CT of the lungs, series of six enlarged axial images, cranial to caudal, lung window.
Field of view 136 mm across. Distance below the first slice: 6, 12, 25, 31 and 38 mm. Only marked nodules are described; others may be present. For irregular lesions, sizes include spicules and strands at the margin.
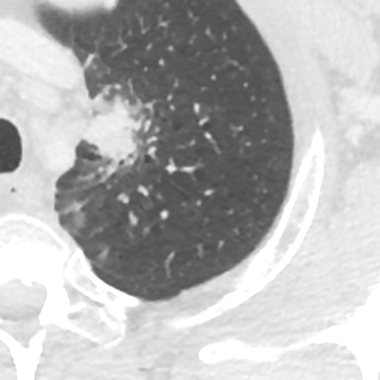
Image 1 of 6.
A solid mass is seen in the lung; it measures about 31 by 21 mm on this slice.
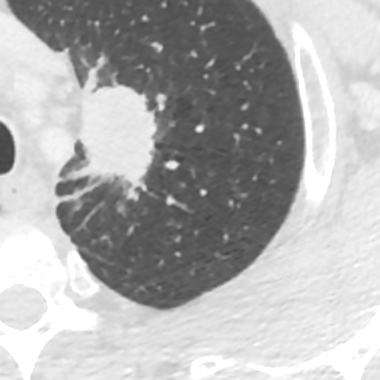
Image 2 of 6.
There is a lobulated or irregular solid mass in the lung, against the mediastinum or hilum, measuring about 53 by 37 mm. It is dense throughout, with no ground-glass part.
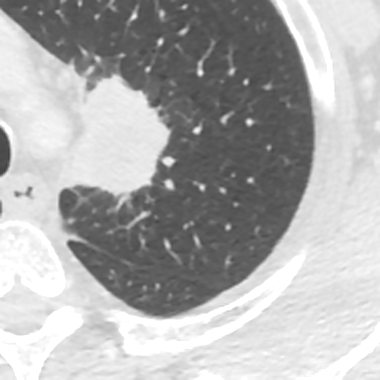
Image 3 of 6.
A solid mass is seen in the lung, abutting the mediastinal or hilar structures; it measures about 46 by 35 mm on this slice.
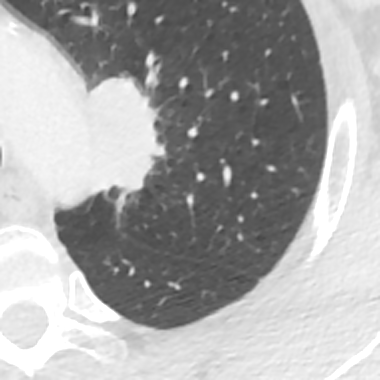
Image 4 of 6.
Solid mass in the lung, about 42 by 30 mm.
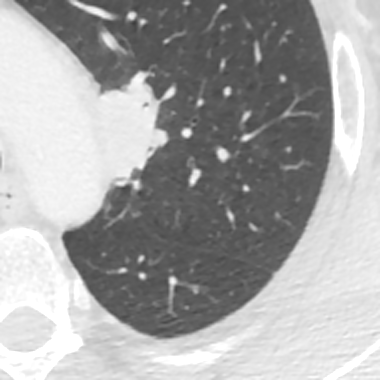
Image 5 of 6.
A solid mass is seen in the lung; it measures about 36 by 22 mm on this slice.
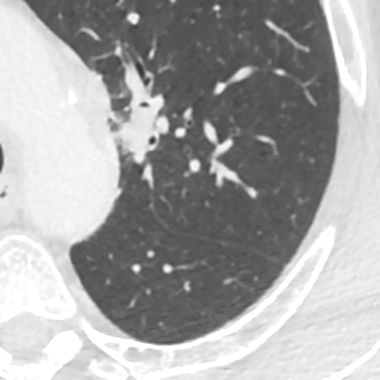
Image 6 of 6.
Solid nodule in the lung, about 16 by 13 mm.
Conclusion: Solid mass in the lung, up to 53 mm on these images.